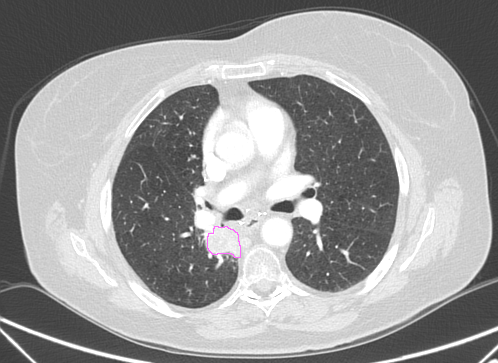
Thoracic CT with intravenous contrast, axial image, lung window settings.
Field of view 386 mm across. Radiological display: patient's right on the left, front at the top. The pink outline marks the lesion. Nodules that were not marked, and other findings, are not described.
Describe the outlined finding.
This slice shows a solid mass of about 30 by 24 mm in the right mid zone, posteriorly.